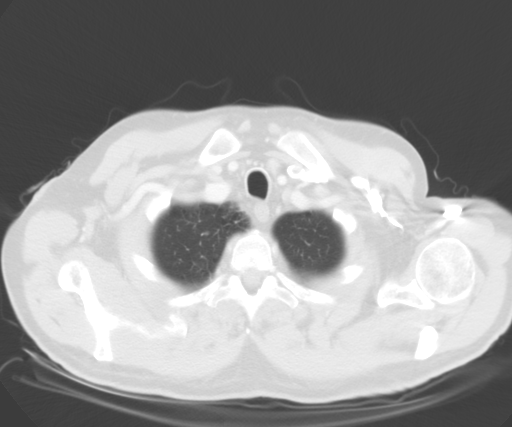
Chest CT with intravenous contrast, transverse slice, lung window settings.
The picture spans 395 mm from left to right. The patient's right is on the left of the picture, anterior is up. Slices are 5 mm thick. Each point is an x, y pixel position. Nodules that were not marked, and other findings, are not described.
FINDINGS: A lung nodule is seen in the upper zone of the right lung, surrounded by aerated lung; it measures about 0.4 x 0.4 cm on this slice. It lies at (207, 233).
Impression: Lung nodule in the right upper lung, mean diameter 0.4 cm.